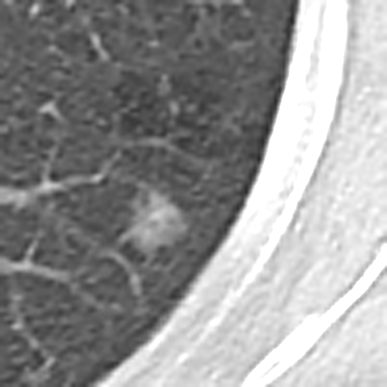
CT of the lungs, targeted axial image, lung window (level -600, width 1600 HU).
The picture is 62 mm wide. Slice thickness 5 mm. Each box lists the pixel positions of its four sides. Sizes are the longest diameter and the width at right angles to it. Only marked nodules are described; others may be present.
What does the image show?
Nodule in the lung, subpleural, about 10 x 9 mm.
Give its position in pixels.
Position: left=133, top=191, right=182, bottom=249.